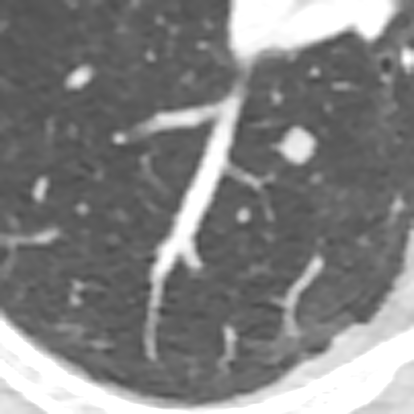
CT of the lungs, magnified axial slice, lung window.
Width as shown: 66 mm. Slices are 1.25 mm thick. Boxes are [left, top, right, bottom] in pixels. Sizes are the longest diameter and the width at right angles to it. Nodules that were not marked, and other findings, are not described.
- Findings: Solid nodule in the lung, surrounded by aerated lung, about 0.6 x 0.5 cm.
- Appearance: It is dense throughout, with no ground-glass part.
- Position: Its bounding box is [283, 131, 315, 167].